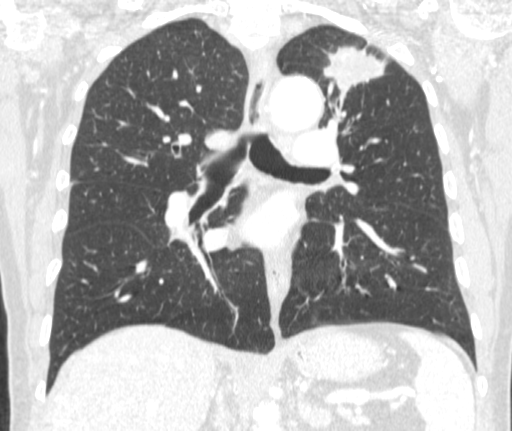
CT of the lungs, contrast-enhanced, coronal reformat, lung window.
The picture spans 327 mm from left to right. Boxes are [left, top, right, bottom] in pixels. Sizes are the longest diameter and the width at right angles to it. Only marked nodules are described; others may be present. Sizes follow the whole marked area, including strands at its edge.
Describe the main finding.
A solid mass is seen in the left upper lobe; it measures about 4.0 x 3.5 cm on this plane.
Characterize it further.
It is dense throughout, with no ground-glass part.
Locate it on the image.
Its bounding box is [324, 45, 386, 101].